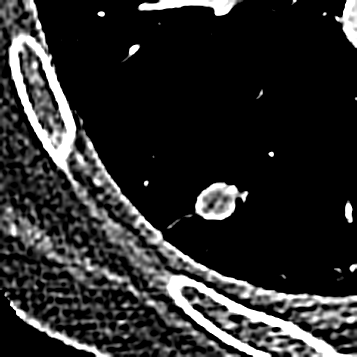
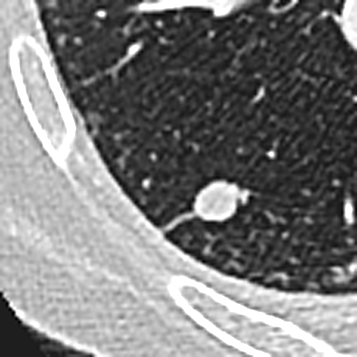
CT of the lungs, several views of one nodule.
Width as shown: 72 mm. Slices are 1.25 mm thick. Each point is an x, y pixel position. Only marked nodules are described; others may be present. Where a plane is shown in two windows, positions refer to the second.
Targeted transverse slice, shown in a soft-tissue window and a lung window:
A solid nodule is seen in the lung, subpleural; it measures about 11 x 8 mm on this slice. It lies about 7 mm from the chest wall pleura.
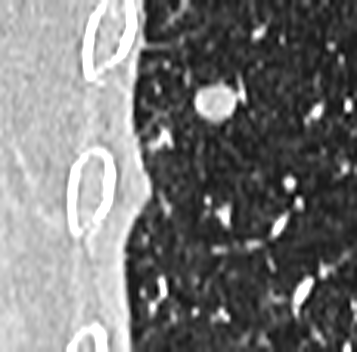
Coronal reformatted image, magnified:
At this level it is about 10 x 9 mm. It lies at (217, 104).
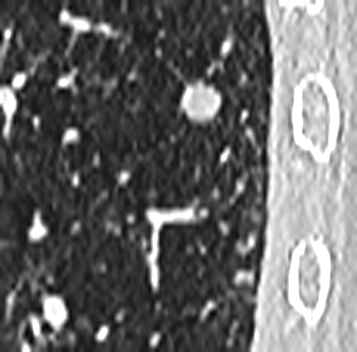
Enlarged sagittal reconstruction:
It measures about 9 mm on this plane. It lies at (202, 104).
Summary: Solid nodule in the lung. It has a volume of about 370 mm³ and a craniocaudal extent of 9 mm.